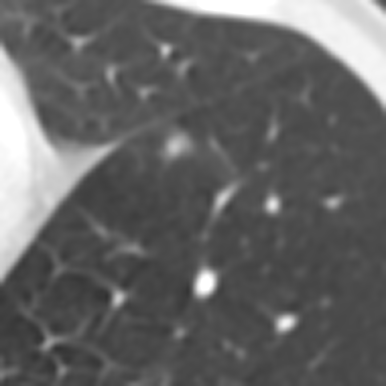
CT of the lungs, targeted axial slice, lung window.
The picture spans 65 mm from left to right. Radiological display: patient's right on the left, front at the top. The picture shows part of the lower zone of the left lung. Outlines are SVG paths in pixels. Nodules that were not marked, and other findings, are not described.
- Findings: This slice shows a nodule of about 6 by 4 mm in the left lower lung, away from the chest wall.
- Position: Its outline runs through M189 135L179 132L168 142V161L193 153Z.